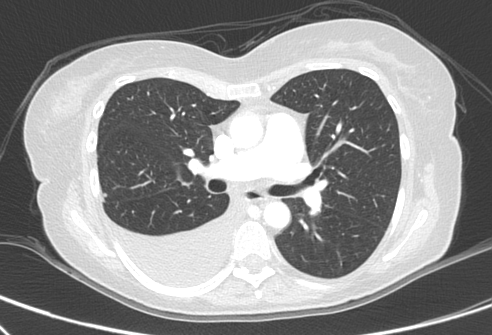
Thoracic CT, axial slice, lung window (level -600, width 1500 HU).
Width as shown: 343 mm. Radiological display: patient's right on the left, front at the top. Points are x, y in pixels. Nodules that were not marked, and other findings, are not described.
FINDINGS: There is a nodule in the right lung, posteriorly, in contact with the chest wall pleura, measuring about 4 mm. Position: (105, 194).
Conclusion: Right lung: nodule, mean diameter 3 mm.